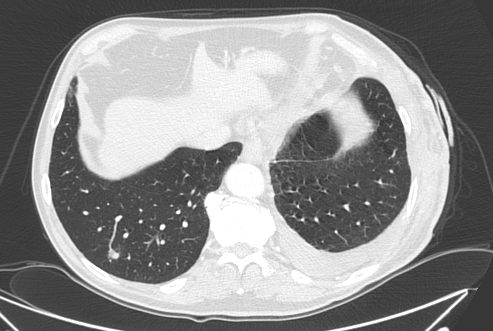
Thoracic CT, contrast-enhanced, axial image, lung window settings.
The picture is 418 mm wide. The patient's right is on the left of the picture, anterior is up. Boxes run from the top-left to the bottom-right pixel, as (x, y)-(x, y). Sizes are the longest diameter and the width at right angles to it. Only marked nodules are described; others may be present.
FINDINGS: Nodule in the right lower lung, posteriorly, about 11 x 9 mm. It lies within (108, 248)-(118, 259).
Conclusion: Nodule in the right lower zone, 11 mm.